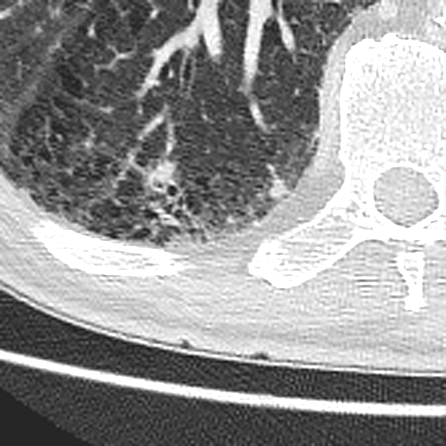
CT of the lungs, magnified transverse slice, lung window (level -500, width 1500 HU).
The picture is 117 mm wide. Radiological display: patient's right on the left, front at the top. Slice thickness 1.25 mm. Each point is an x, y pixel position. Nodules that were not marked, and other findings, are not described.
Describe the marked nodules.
This slice shows two pulmonary nodules. (1) Solid nodule, 8 by 6 mm, at (165, 174). (2) 6 by 4 mm nodule, at (278, 189).